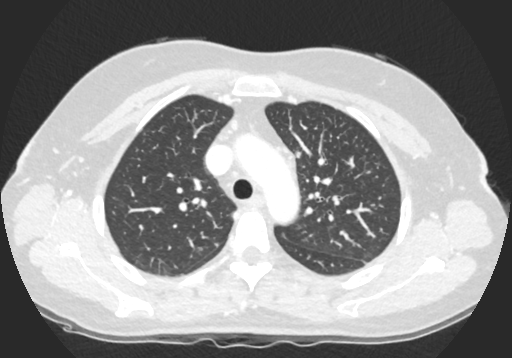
Chest CT with intravenous contrast, series of seven axial images, cranial to caudal, lung window settings.
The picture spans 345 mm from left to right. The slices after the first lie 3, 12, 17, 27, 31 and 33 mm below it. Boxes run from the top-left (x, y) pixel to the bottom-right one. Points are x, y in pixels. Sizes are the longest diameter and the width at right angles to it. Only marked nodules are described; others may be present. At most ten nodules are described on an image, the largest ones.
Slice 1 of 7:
This slice shows three pulmonary nodules. (1) 4 mm nodule in the upper zone of the right lung, posteriorly, at (199, 248). (2) 4 mm nodule in the upper zone of the right lung, posteriorly, at (217, 245). (3) Nodule, 5 mm, in the left upper zone, anterior, against the mediastinum or hilum, at (299, 153).
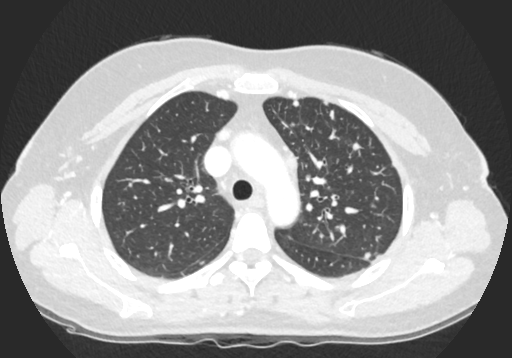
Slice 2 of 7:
Five nodules are seen on this slice. (1) 4 mm nodule in the left upper zone, anteriorly, surrounded by aerated lung, at (292, 124). (2) 6 mm nodule in the left upper zone, anteriorly, within (292, 100) to (299, 107). (3) Nodule, 4 mm, in the left upper zone, posterior, surrounded by aerated lung, at (322, 236). (4) 6 mm nodule in the upper zone of the left lung, anteriorly, within (353, 143) to (361, 151). (5) 5 mm nodule in the left upper zone, posteriorly, close to the pleura, within (364, 252) to (370, 259).
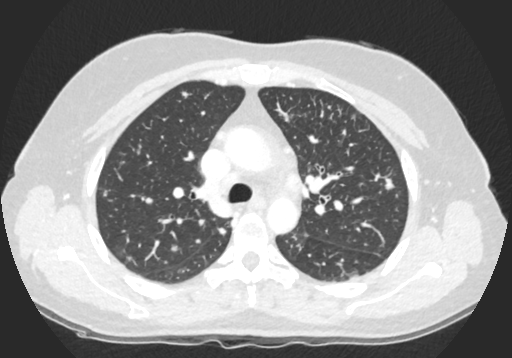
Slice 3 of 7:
Nine nodules are seen on this slice. (1) 5 mm nodule in the right upper zone, peripheral, at (106, 193). (2) Nodule, 5 mm, in the upper zone of the right lung, away from the chest wall, within (146, 198) to (152, 204). (3) 2 mm nodule in the upper zone of the right lung, posteriorly, at (166, 262). (4) Nodule, 6 mm, in the upper zone of the right lung, posterior, away from the chest wall, within (171, 245) to (179, 251). (5) Nodule, 6 mm, in the right upper zone, anterior, close to the pleura, within (180, 90) to (188, 98). (6) 4 mm nodule in the right upper lung, posterior, away from the chest wall, at (198, 241). (7) Nodule, 6 by 4 mm, in the right upper lung, within (199, 219) to (205, 227). (8) Nodule, 7 mm, in the right upper zone, posterior, within (218, 228) to (227, 236). (9) Nodule, 6 mm, in the upper zone of the left lung, peripheral, within (385, 184) to (395, 190).
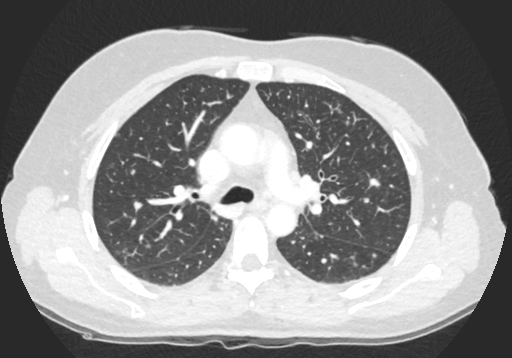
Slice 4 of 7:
Seven nodules are seen on this slice. (1) 4 mm nodule in the right lung, at (133, 173). (2) 8 by 6 mm nodule in the right upper lung, away from the chest wall, within (134, 201) to (142, 212). (3) 4 mm nodule in the right lung, posteriorly, within (145, 244) to (151, 248). (4) Nodule, 7 by 4 mm, in the right lung, within (211, 214) to (218, 221). (5) 4 mm nodule in the left lung, away from the chest wall, at (366, 200). (6) Nodule, 6 mm, in the left upper zone, away from the chest wall, within (370, 179) to (379, 186). (7) Nodule, 4 mm, in the upper zone of the left lung, posteriorly, peripheral, at (374, 255).
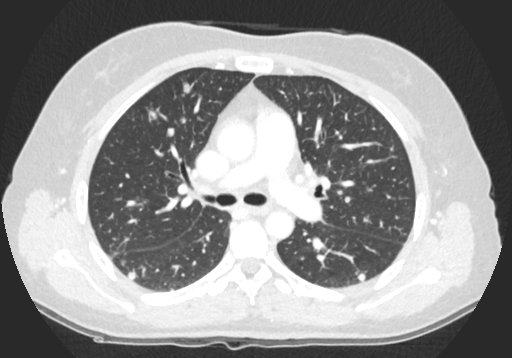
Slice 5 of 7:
This slice shows nine pulmonary nodules. (1) Nodule, 4 mm, in the right mid lung, posterior, at (123, 262). (2) 6 mm nodule in the right lung, posterior, in contact with the chest wall pleura, within (128, 270) to (135, 279). (3) Nodule, 9 by 6 mm, in the right lung, anterior, peripheral, within (148, 110) to (158, 121). (4) 6 mm nodule in the right lung, anteriorly, away from the chest wall, within (167, 129) to (174, 137). (5) Solid nodule, 8 by 6 mm, in the right lung, anteriorly, within (185, 82) to (191, 93). (6) Nodule, 5 mm, in the left lung, within (338, 190) to (344, 196). (7) Nodule, 5 mm, in the left lung, surrounded by aerated lung, within (345, 196) to (351, 203). (8) 7 mm nodule in the left lung, posteriorly, in contact with the chest wall pleura, within (357, 273) to (366, 280). (9) 3 mm nodule in the left lung, close to the pleura, at (392, 149).
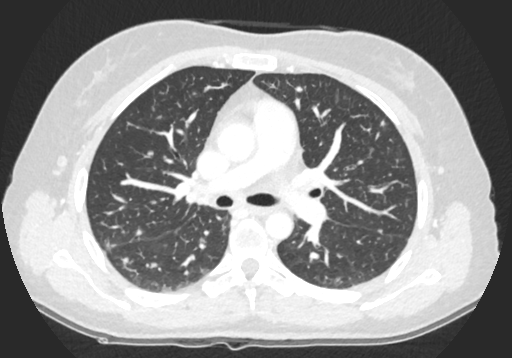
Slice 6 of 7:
Nine nodules are seen on this slice. (1) Nodule, 6 by 4 mm, in the right mid lung, posteriorly, at (126, 260). (2) 6 mm nodule in the right mid lung, posterior, surrounded by aerated lung, within (135, 229) to (143, 236). (3) Nodule, 5 mm, in the right mid zone, surrounded by aerated lung, within (148, 151) to (154, 156). (4) 5 mm nodule in the right mid lung, posterior, within (151, 264) to (157, 268). (5) 5 mm nodule in the right mid zone, posteriorly, subpleural, at (187, 272). (6) Nodule, 6 by 4 mm, in the mid zone of the right lung, posterior, away from the chest wall, within (200, 237) to (207, 243). (7) 6 by 4 mm nodule in the left mid lung, anterior, subpleural, within (296, 86) to (303, 91). (8) 7 mm nodule in the left mid lung, posterior, within (311, 252) to (321, 260). (9) 4 mm nodule in the left mid zone, anteriorly, peripheral, at (383, 124).
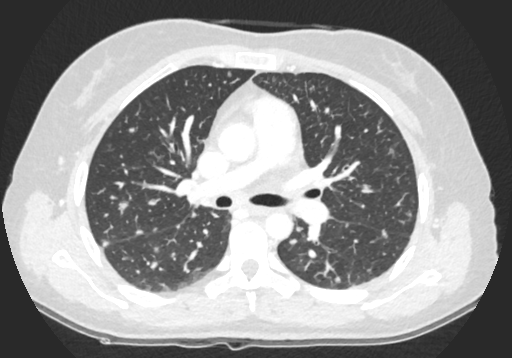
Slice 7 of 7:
Numerous pulmonary nodules are seen on this slice. (1) Nodule, 5 mm, in the right mid zone, posterior, within (103, 241) to (110, 247). (2) 7 by 4 mm nodule in the mid zone of the right lung, surrounded by aerated lung, within (120, 201) to (127, 210). (3) 4 mm nodule in the mid zone of the right lung, at (131, 130). (4) 5 mm nodule in the mid zone of the right lung, within (149, 200) to (156, 205). (5) 7 by 4 mm nodule in the right mid lung, posterior, within (151, 261) to (158, 269). (6) Nodule, 4 mm, in the right mid lung, posterior, at (156, 249). (7) Nodule, 5 mm, in the mid zone of the right lung, posterior, at (199, 245). (8) Nodule, 6 by 4 mm, in the mid zone of the left lung, posteriorly, within (288, 239) to (297, 245). (9) Nodule, 5 mm, in the left mid zone, posterior, within (334, 276) to (340, 282). (10) Nodule, 6 by 4 mm, in the mid zone of the left lung, surrounded by aerated lung, within (362, 184) to (370, 190).
Conclusion: Multiple pulmonary nodules in both lungs.